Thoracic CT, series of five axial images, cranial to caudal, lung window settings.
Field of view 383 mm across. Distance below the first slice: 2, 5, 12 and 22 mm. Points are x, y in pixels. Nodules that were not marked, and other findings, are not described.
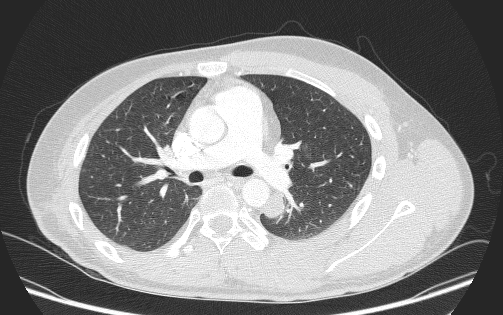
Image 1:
An oval solid nodule is seen in the left mid zone, posterior, abutting the mediastinal or hilar structures; it measures about 21 x 14 mm on this slice. It lies at (277, 204).
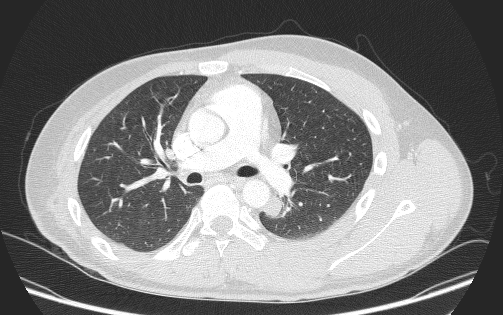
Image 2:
There is a solid nodule in the left mid zone, posteriorly, measuring about 15 x 12 mm. Location on the image: (274, 207).
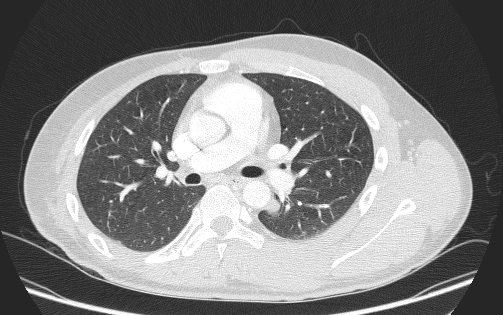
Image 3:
Solid nodule in the mid zone of the left lung, posteriorly, about 11 x 10 mm. It is larger on the slices above. It lies at (274, 207).
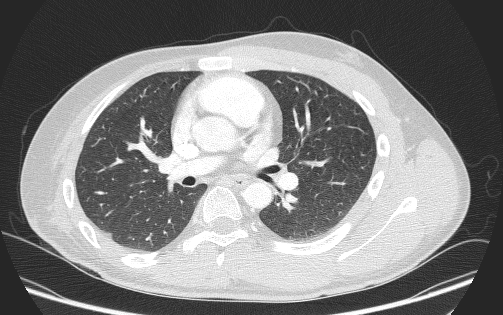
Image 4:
No nodule is recorded at this level.
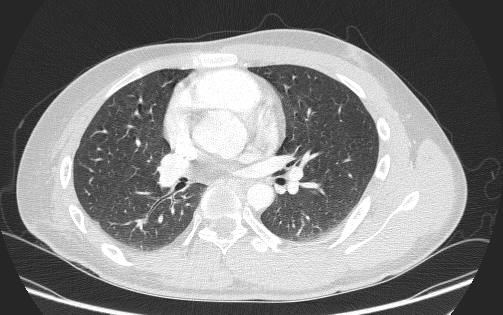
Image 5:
No marked nodule on this slice.
IMPRESSION: Solid nodule in the mid zone of the left lung, up to 21 mm on these images.